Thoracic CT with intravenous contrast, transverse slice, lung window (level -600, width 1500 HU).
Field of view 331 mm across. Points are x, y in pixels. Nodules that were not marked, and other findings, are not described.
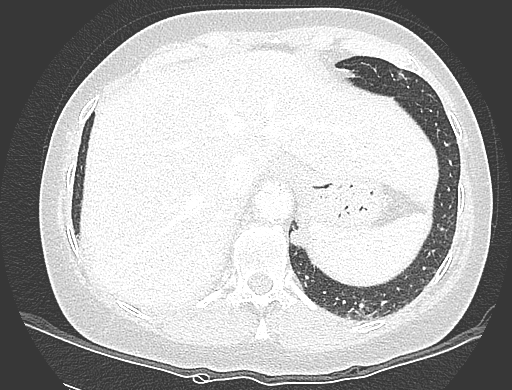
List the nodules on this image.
Two nodules are seen on this slice. (1) 12 by 8 mm nodule in the lower zone of the left lung, at (295, 239). (2) Nodule, 5 mm, in the left lower zone, anteriorly, at (401, 75).